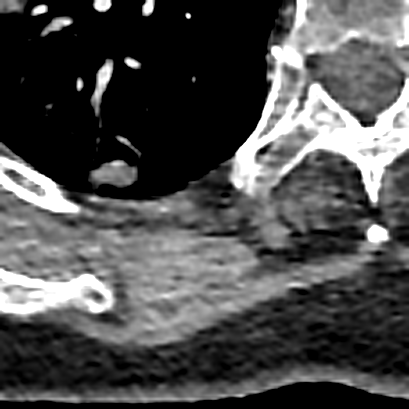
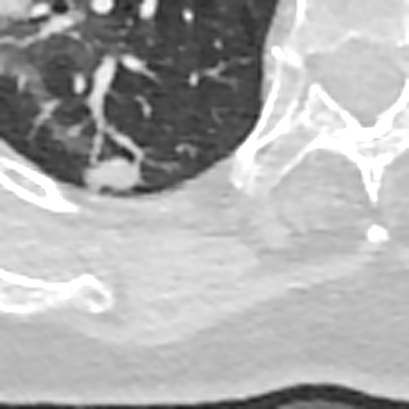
CT of the lungs, enlarged axial image, shown in a soft-tissue window and a lung window.
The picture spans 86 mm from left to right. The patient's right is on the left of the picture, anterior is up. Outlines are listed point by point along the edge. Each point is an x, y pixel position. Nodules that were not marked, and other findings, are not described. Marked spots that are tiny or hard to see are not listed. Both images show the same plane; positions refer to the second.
- Findings: There is a solid nodule in the lung, in contact with the chest wall pleura, measuring about 13 x 8 mm.
- Position: Its outline runs through (142, 170) (115, 155) (90, 166) (83, 173) (83, 181) (96, 193) (106, 189) (129, 193) (142, 185).
- Impression: 13 mm solid nodule in the lung.